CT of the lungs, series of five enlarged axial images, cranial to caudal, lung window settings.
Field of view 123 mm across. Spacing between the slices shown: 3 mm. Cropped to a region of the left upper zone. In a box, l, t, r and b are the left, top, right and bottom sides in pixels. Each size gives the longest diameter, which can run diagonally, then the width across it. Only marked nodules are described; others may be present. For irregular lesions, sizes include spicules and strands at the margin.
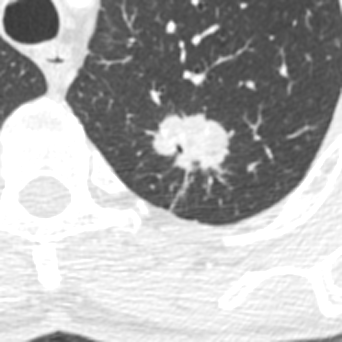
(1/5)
This slice shows a solid pulmonary nodule of about 26 x 18 mm in the left upper lung, away from the chest wall. Its bounding box is l=156, t=118, r=223, b=164.
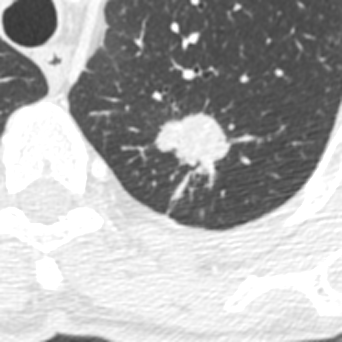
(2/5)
There is an irregular solid pulmonary nodule in the left upper lung, away from the chest wall, measuring about 26 x 21 mm. Its bounding box is l=157, t=114, r=227, b=174.
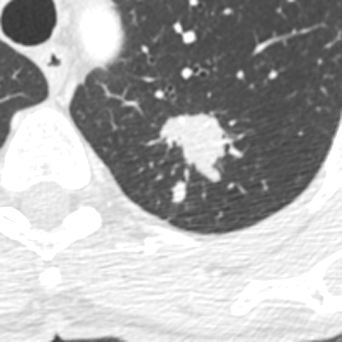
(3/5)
Two nodules are seen on this slice. (1) 6 x 4 mm solid pulmonary nodule in the left lung, peripheral, within l=175, t=184, r=183, b=201. (2) Solid pulmonary nodule, 27 x 18 mm, in the left upper lung, surrounded by aerated lung, within l=162, t=116, r=228, b=179.
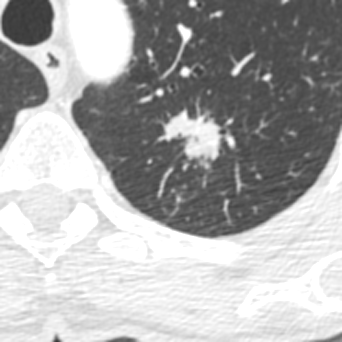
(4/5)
A solid pulmonary nodule is seen in the left upper lung; it measures about 21 x 14 mm on this slice. It lies within l=166, t=112, r=218, b=157.
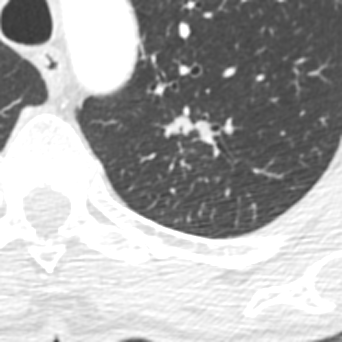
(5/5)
There is a solid pulmonary nodule in the left upper lung, measuring about 9 x 6 mm in its largest part. On this slice it appears as two separate parts. Its bounding box is l=195, t=121, r=212, b=142.
Summary: These slices show two nodules in the left lung.